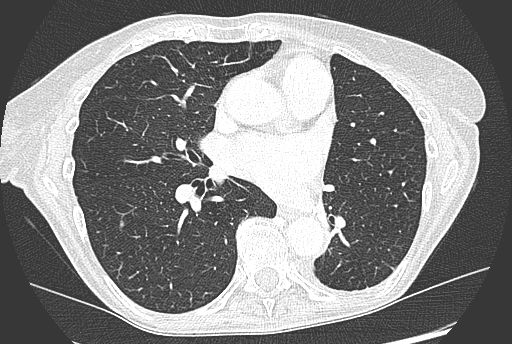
Thoracic CT, transverse slice, lung window (level -600, width 1500 HU).
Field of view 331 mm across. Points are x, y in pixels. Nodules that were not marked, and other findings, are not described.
FINDINGS: There is a nodule in the mid zone of the right lung, surrounded by aerated lung, measuring about 0.6 x 0.3 cm. Position: (122, 224).
Impression: Right mid lung: nodule, 0.6 cm.